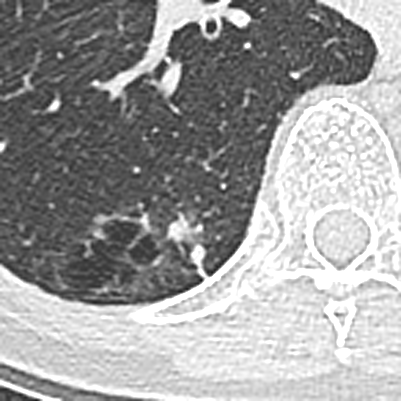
Thoracic CT, series of five magnified axial images, cranial to caudal, lung window.
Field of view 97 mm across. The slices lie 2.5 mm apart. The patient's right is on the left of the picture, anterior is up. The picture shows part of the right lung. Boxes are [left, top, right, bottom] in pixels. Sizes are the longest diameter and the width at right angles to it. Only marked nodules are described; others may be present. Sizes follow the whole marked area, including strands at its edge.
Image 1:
There is a solid nodule in the right lung, measuring about 0.6 x 0.5 cm. It is larger on the slices below. Its bounding box is [168, 217, 188, 238].
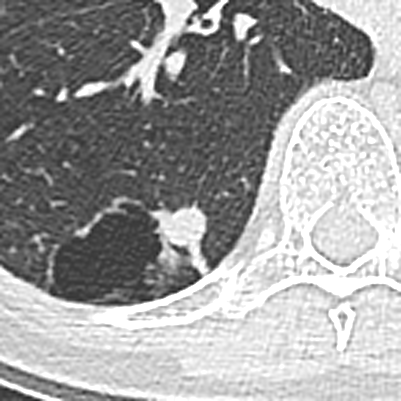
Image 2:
Solid nodule in the right lung, about 1.2 x 0.8 cm. This slice passes near its upper edge. Position: [162, 212, 208, 243].
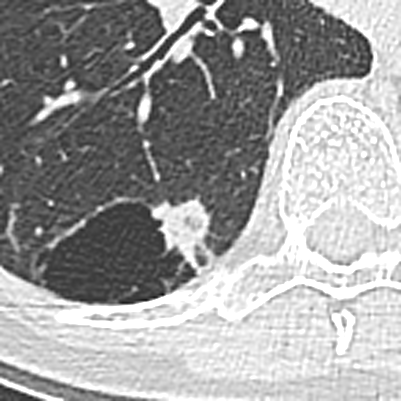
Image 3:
This slice shows a lobulated or irregular solid nodule of about 1.8 x 1.3 cm in the right lung. It is of uniform soft-tissue density and hides the vessels within it. Location on the image: [151, 201, 210, 270].
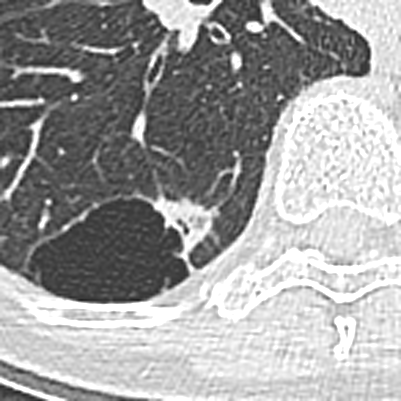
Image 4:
This slice shows a solid nodule of about 1.6 x 1.1 cm in the right lung. It lies within [157, 203, 210, 262].
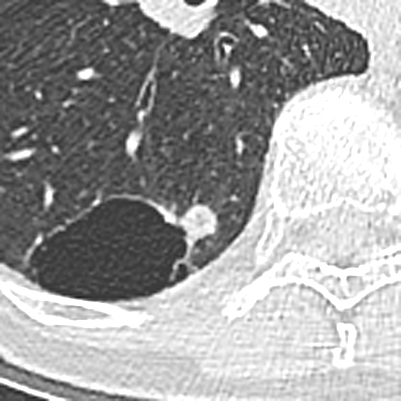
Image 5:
There is a solid nodule in the right lung, measuring about 1.1 x 1.0 cm. It lies within [176, 201, 216, 243].
Summary: Solid nodule in the right lung. It has a volume of about 1 mL and a craniocaudal extent of 12 mm.